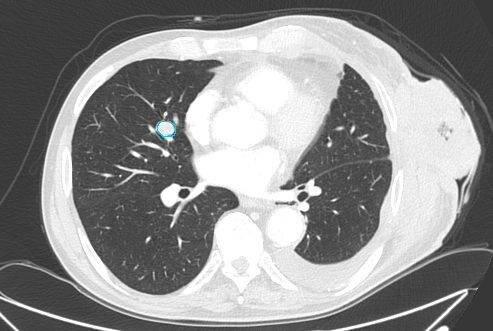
CT of the chest, contrast-enhanced, transverse slice, lung window (level -600, width 1500 HU).
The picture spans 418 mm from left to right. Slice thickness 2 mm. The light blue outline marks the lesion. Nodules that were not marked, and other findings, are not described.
Description: This slice shows a solid lung nodule of about 1.5 x 1.2 cm in the right mid zone, away from the chest wall. It is dense throughout, with no ground-glass part.